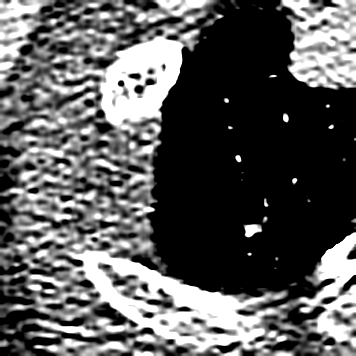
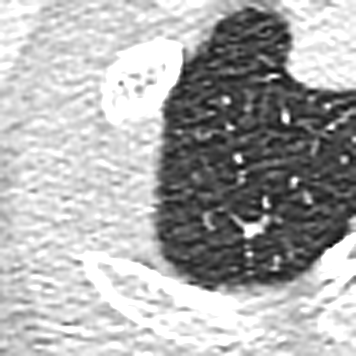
Chest CT, multiplanar views of a pulmonary nodule.
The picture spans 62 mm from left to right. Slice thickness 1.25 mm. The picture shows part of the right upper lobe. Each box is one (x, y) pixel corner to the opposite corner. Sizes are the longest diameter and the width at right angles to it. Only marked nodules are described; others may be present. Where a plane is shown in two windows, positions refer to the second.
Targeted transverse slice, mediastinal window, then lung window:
A pulmonary nodule is seen in the right upper lobe, peripheral; it measures about 0.5 x 0.3 cm on this slice. It lies about 8 mm from the chest wall pleura. It lies within (245, 217) to (270, 240).
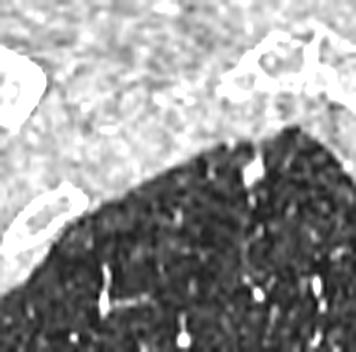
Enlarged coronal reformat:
A pulmonary nodule is seen in the right upper lobe; it measures about 0.4 x 0.4 cm on this plane. Position: (248, 156) to (267, 178).
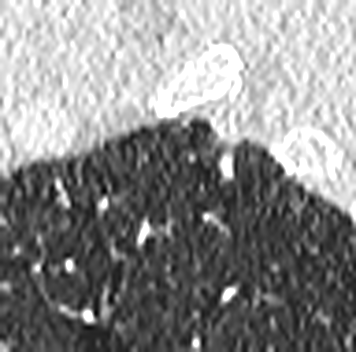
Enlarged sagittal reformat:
A pulmonary nodule is seen in the right upper lobe; it measures about 0.4 x 0.2 cm on this plane. Location on the image: (221, 156) to (234, 178).
IMPRESSION: Pulmonary nodule in the right upper lobe. It measures 0.5 x 0.3 cm on its widest slice and 4 mm from top to bottom, volume about 31 mm³.